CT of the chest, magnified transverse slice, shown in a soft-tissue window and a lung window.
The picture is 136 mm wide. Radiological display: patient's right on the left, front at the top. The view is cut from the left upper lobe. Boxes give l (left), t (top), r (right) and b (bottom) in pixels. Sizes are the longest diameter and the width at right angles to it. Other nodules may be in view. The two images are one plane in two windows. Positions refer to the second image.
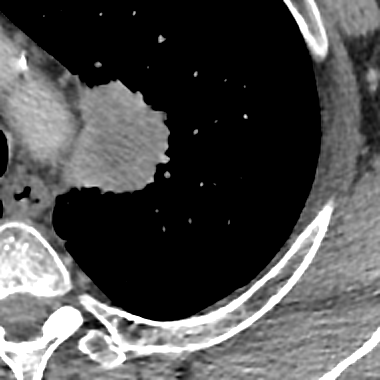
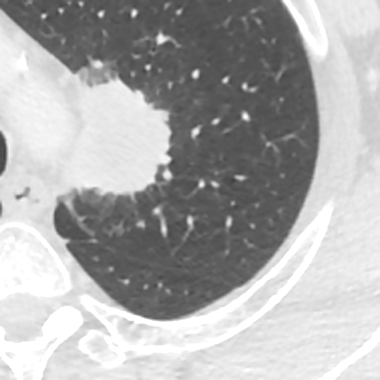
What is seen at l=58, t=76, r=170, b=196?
Solid lung mass in the left upper lobe, abutting the mediastinal or hilar structures, about 4.8 x 4.8 cm. It is dense throughout, with no ground-glass part. On the soft-tissue window it remains visible, about 60 HU.